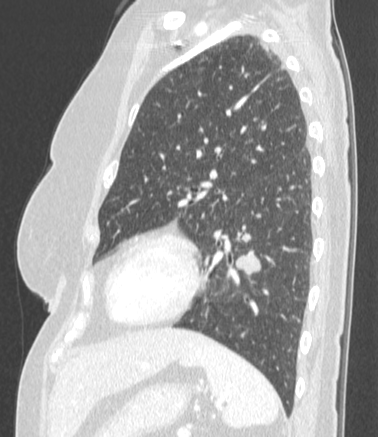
CT of the lungs, contrast-enhanced, sagittal reconstruction, lung window.
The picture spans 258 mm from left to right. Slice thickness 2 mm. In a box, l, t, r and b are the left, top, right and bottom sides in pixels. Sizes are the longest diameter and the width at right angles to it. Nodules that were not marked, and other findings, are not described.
A solid nodule is seen in the lung, posteriorly; it measures about 1.7 x 1.6 cm on this plane. Its bounding box is l=237, t=253, r=260, b=275.